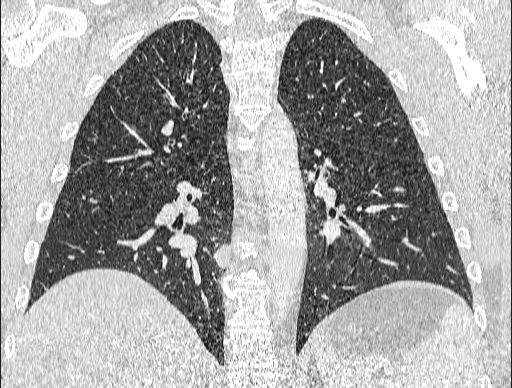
CT of the lungs, coronal reformatted image, lung window (level -450, width 1500 HU).
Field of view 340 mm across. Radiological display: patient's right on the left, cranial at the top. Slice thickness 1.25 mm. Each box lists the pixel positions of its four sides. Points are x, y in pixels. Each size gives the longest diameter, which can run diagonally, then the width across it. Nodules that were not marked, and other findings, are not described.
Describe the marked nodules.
This plane shows two pulmonary nodules. (1) Solid pulmonary nodule, 16 by 10 mm, in the right lower lobe, within left=216, top=245, right=231, bottom=268. (2) Solid pulmonary nodule, 4 mm, in the left lower lobe, at (324, 295).